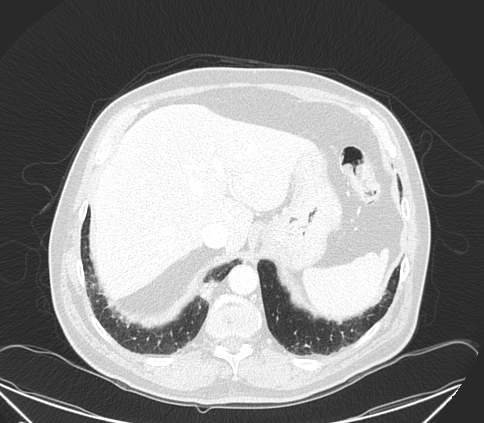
Chest CT, contrast-enhanced, whole-chest slice followed by magnified views.
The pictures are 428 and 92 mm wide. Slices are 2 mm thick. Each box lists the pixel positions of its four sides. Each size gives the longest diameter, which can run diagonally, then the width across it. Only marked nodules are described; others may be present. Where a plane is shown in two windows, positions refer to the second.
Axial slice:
A solid nodule is seen in the right basal zone; it measures about 20 by 16 mm on this slice. It lies within left=200, top=280, right=219, bottom=302.
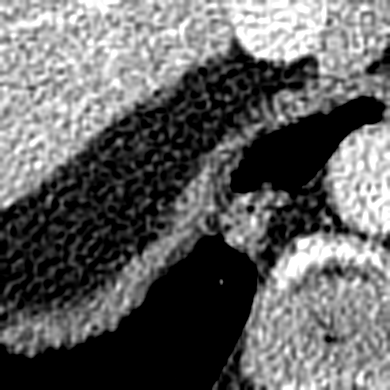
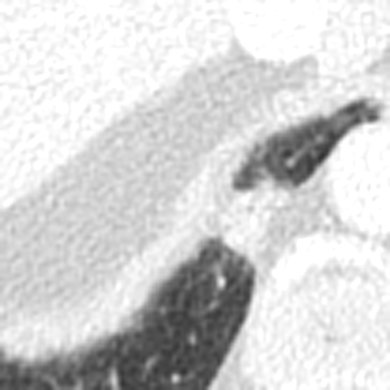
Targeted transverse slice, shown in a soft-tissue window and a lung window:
A solid nodule is seen in the lung; it measures about 20 by 16 mm on this slice. It is of soft-tissue attenuation, about 20 HU. Its bounding box is left=221, top=181, right=295, bottom=264.
IMPRESSION: Solid nodule in the right basal zone, up to 20 mm on these images.